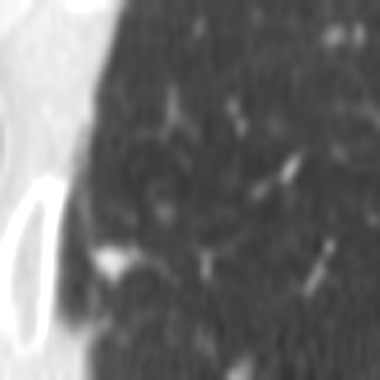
Thoracic CT, sagittal reformatted image, magnified, lung window (level -550, width 1400 HU).
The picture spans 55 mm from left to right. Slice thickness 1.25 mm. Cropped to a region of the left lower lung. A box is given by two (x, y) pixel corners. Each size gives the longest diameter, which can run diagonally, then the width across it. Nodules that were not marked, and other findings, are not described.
Findings: A lung nodule is seen in the left lower lung; it measures about 7 mm on this plane. It lies within (91, 242)-(139, 275).
Summary: Lung nodule in the left lower zone, 6 mm in average diameter.